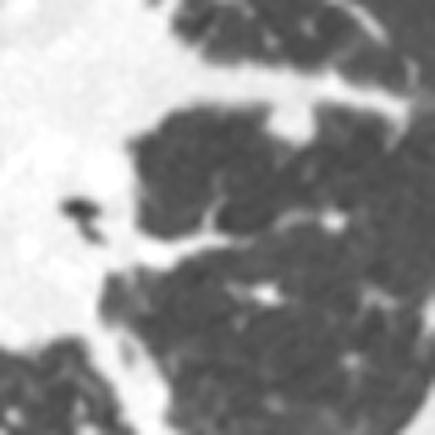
CT of the chest, targeted axial image, lung window settings.
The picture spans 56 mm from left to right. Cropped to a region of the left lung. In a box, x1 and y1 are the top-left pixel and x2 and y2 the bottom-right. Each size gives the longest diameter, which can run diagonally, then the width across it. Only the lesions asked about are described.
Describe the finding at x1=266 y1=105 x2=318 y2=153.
Solid nodule in the left lung, about 8 x 6 mm. It is dense throughout, with no ground-glass part.